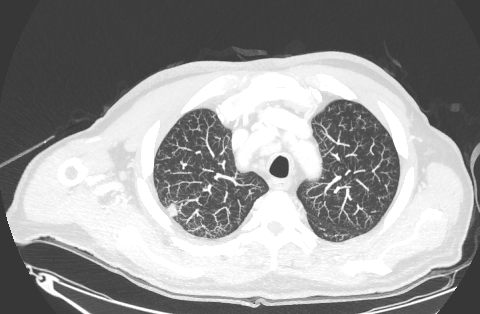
Chest CT, axial maximum intensity projection, 11 mm slab, lung window.
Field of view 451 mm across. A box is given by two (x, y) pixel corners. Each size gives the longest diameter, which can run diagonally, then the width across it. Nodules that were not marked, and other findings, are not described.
FINDINGS: A solid nodule is seen in the right upper zone, posterior; it measures about 1.3 x 1.2 cm on this projection. It lies within (167, 204)-(178, 217).
Impression: 1.3 cm solid nodule in the right upper lung.